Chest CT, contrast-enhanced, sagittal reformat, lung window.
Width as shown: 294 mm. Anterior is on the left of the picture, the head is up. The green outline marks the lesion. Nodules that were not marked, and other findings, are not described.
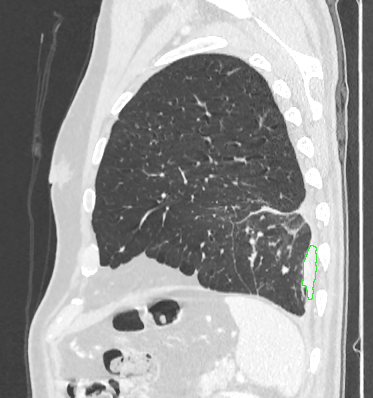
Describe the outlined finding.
This plane shows an elongated opacity of about 4.2 x 0.9 cm in the basal zone, posteriorly.
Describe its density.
It is of uniform soft-tissue density and hides the vessels within it.